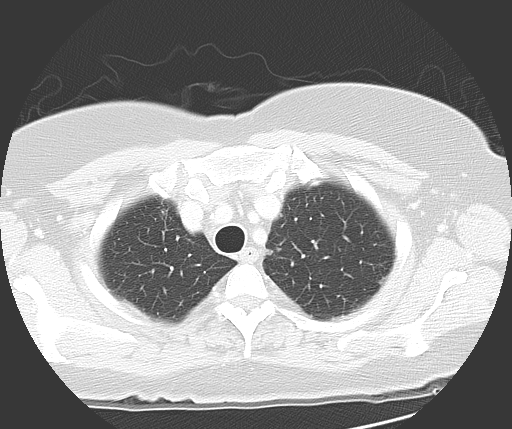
Thoracic CT, transverse slice, lung window settings.
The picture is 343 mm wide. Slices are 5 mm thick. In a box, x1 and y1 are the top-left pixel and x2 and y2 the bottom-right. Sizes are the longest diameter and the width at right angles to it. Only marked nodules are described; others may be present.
FINDINGS: A nodule is seen in the upper zone of the left lung, against the mediastinum or hilum; it measures about 5 mm on this slice. Position: x1=267 y1=249 x2=273 y2=255.
Impression: Nodule in the left upper zone, 5 mm in average diameter.